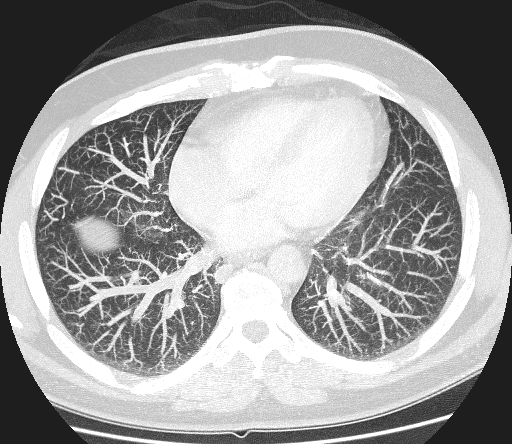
Thoracic CT with intravenous contrast, axial maximum intensity projection, 11 mm slab, lung window settings.
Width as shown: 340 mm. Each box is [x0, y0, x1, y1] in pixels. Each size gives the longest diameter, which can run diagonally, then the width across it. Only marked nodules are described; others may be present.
An oval solid pulmonary nodule is seen in the right lower lobe; it measures about 16 by 10 mm on this projection. Position: [214, 264, 233, 283].